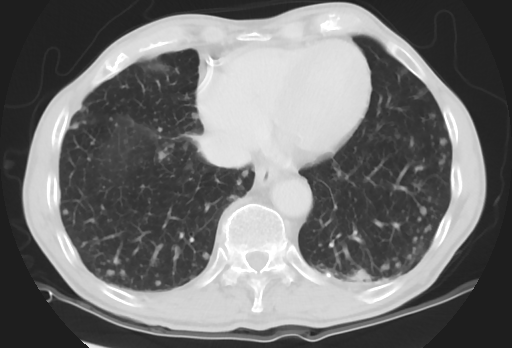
Chest CT, contrast-enhanced, axial slice, lung window (level -450, width 1500 HU).
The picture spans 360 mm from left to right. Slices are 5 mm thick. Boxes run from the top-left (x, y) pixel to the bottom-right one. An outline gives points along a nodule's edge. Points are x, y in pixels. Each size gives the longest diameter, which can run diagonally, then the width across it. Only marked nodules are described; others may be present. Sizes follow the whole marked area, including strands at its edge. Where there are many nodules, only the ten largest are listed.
This slice shows many nodules. (1) 8 x 6 mm nodule in the right basal lung, in contact with the chest wall pleura, within (69, 121) to (79, 130). (2) Nodule, 7 x 5 mm, in the right basal zone, posterior, subpleural, within (106, 269) to (115, 276). (3) Nodule, 7 x 5 mm, in the basal zone of the right lung, surrounded by aerated lung, within (159, 150) to (166, 160). (4) Nodule, 6 mm, in the right basal lung, posteriorly, within (202, 253) to (209, 261). (5) 18 x 10 mm lesion in the left basal zone, posterior, outline 349,276 352,279 371,280 374,278 374,275 370,274 364,267 361,267 350,274. (6) Irregular nodule or cluster of touching nodules, 21 x 7 mm, in the basal zone of the left lung, posterior, within (408, 234) to (423, 259). (7) 7 x 5 mm cluster of touching nodules or irregular nodule in the basal zone of the left lung, posterior, within (417, 206) to (427, 222). (8) Nodule, 7 x 4 mm, in the left basal lung, posteriorly, close to the pleura, within (424, 224) to (432, 232). (9) 7 x 5 mm nodule in the basal zone of the left lung, subpleural, within (439, 139) to (447, 147). (10) Nodule, 9 x 5 mm, in the left basal zone, close to the pleura, within (439, 154) to (447, 166).